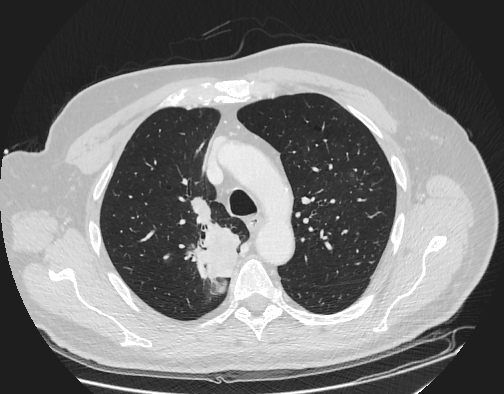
CT of the lungs, an overview slice, then enlarged views.
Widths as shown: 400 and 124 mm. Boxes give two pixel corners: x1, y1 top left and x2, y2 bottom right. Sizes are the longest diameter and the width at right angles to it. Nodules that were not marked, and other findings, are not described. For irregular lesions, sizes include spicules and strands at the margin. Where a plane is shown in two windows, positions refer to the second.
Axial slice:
Irregular mass or group of merging nodules in the right upper lobe, abutting the mediastinal or hilar structures, about 68 by 39 mm. Position: x1=192 y1=198 x2=239 y2=279.
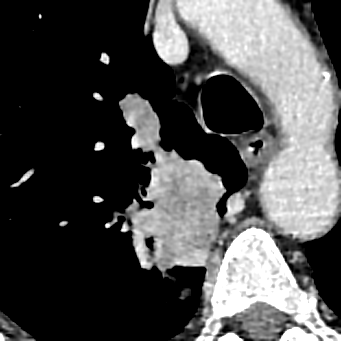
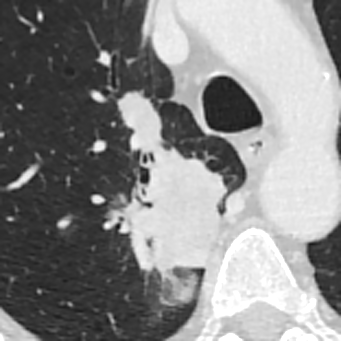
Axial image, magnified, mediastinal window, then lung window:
Irregular mass or group of merging nodules in the right upper lobe, against the mediastinum or hilum, about 68 by 39 mm. It is of uniform soft-tissue density and hides the vessels within it. On the soft-tissue window it remains visible, about 80 HU. It lies within x1=120 y1=94 x2=224 y2=272.
Conclusion: Solid lung mass in the right upper lobe, up to 68 mm on these images.